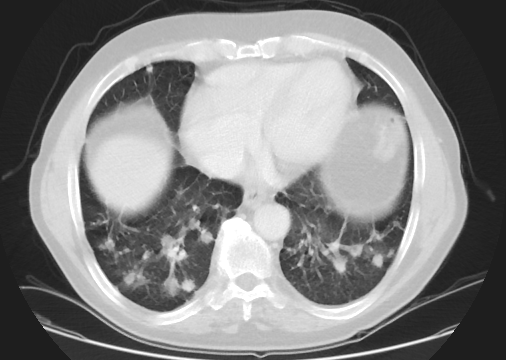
Thoracic CT, axial slice, lung window (level -450, width 1500 HU).
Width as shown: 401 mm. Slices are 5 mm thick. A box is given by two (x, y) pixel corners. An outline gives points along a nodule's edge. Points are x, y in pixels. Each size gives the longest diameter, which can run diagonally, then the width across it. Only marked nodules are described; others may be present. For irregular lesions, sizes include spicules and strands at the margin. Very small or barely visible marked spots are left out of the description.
Findings: At least eight lesions are seen on this slice. (1) Lung nodule, 0.5 x 0.4 cm, in the lower zone of the right lung, posteriorly, at (116, 254). (2) 0.5 x 0.4 cm lung nodule in the lower zone of the right lung, posteriorly, surrounded by aerated lung, within (123, 249)-(129, 253). (3) 1.9 x 1.0 cm solid lung nodule in the right basal lung, posterior, within (123, 273)-(146, 286). (4) 4.0 x 1.4 cm group of merging nodules or irregular mass in the right basal zone, posterior, outline (198, 222) (191, 220) (187, 227) (182, 228) (177, 238) (169, 235) (162, 237) (160, 241) (162, 248) (157, 251) (166, 255) (174, 244) (182, 244) (189, 230) (198, 229). (5) 2.4 x 1.6 cm cluster of touching nodules or irregular nodule in the right basal lung, posteriorly, within (165, 276)-(194, 296). (6) 1.3 x 1.2 cm solid lung nodule in the right basal lung, posterior, within (199, 231)-(213, 244). (7) Solid lesion, 1.4 x 1.4 cm, in the basal zone of the left lung, posterior, within (331, 256)-(347, 273). (8) 1.2 x 1.1 cm solid lesion in the left basal lung, posterior, within (349, 245)-(362, 258).
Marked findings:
Multiple pulmonary lesions in both lungs, up to 4.0 cm here.